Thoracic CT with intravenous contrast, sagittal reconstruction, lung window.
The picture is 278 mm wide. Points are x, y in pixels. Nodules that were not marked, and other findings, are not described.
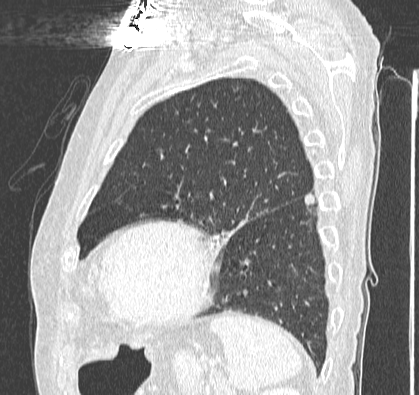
{"findings": "Solid nodule in the mid lung, posterior, about 0.8 x 0.8 cm.", "appearance": "It is dense throughout, with no ground-glass part.", "position": "It lies at (310, 199).", "impression": "Solid nodule in the mid zone, 0.8 cm."}